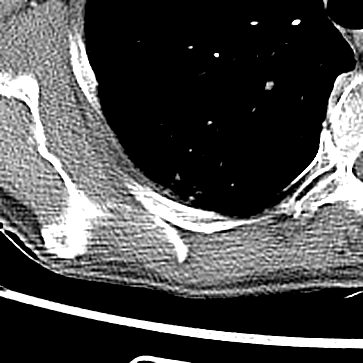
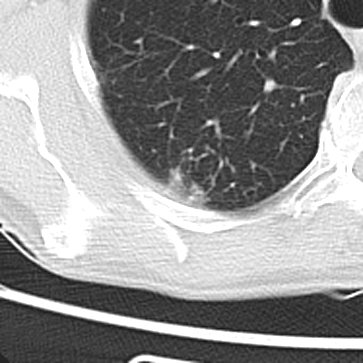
Chest CT, targeted transverse slice, mediastinal window, then lung window.
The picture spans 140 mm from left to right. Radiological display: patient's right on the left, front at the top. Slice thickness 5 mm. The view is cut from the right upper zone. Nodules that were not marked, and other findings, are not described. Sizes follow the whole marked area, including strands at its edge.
FINDINGS: This slice shows a cluster of touching nodules or irregular nodule of about 20 x 9 mm in the right upper zone, against the costal pleura.